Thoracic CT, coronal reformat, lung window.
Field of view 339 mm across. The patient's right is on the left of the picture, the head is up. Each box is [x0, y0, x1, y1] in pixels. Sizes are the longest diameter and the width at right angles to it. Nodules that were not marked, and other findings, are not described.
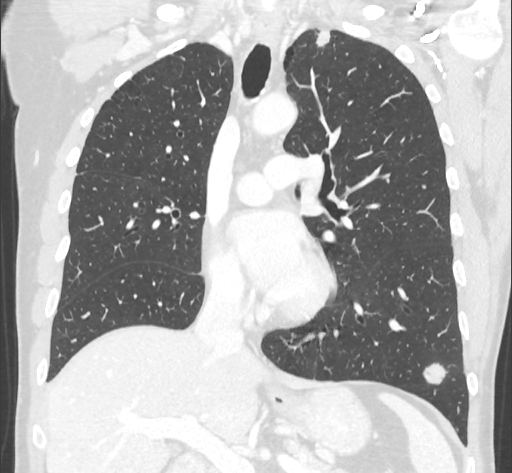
This plane shows two pulmonary nodules. (1) 12 by 9 mm solid lung nodule in the left upper lobe, within [317, 33, 329, 46]. (2) 14 by 12 mm solid lung nodule in the left lower zone, within [425, 364, 444, 383].